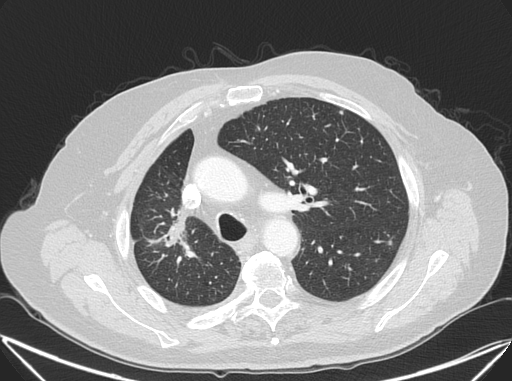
CT of the lungs, four axial slices from top to bottom, lung window settings.
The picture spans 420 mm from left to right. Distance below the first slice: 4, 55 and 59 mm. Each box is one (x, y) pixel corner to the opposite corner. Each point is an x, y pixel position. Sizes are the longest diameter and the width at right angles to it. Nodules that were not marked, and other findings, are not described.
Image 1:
There are two pulmonary nodules on this slice. (1) Nodule, 4 mm, in the left upper lung, anterior, at (341, 112). (2) 4 mm solid nodule in the left lung, at (390, 243).
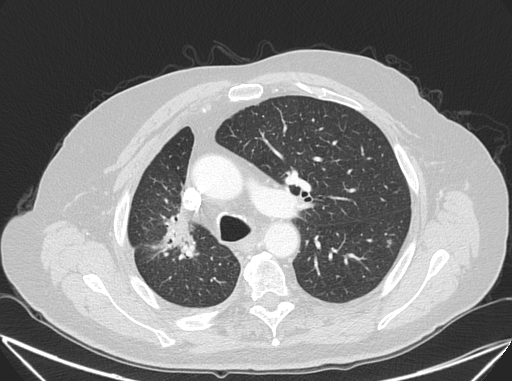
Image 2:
Solid nodule in the left lung, about 5 mm. It lies at (390, 242).
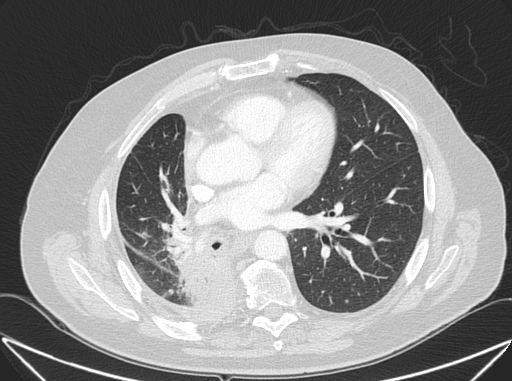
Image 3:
Lesion in the right lung, posterior, about 6 mm. Location on the image: (168, 289) to (174, 295).
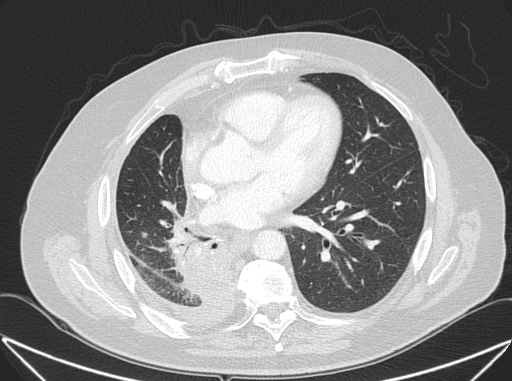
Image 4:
There is a solid nodule in the right lung, measuring about 6 mm. It lies within (142, 233) to (148, 238).
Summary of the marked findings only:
Multiple pulmonary nodules in both lungs.